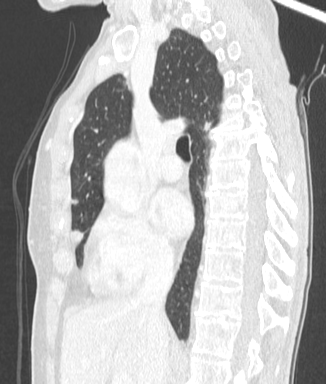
Chest CT with intravenous contrast, sagittal reformatted image, lung window (level -600, width 1600 HU).
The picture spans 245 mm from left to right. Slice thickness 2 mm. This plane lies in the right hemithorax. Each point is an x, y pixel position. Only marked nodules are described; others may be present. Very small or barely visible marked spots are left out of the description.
At least three nodules are seen on this plane. (1) 5 mm nodule in the mid zone of the right lung, anteriorly, at (75, 201). (2) 11 by 10 mm solid nodule in the right lung, anterior, at (77, 235). (3) 8 by 5 mm nodule in the right upper zone, at (207, 126).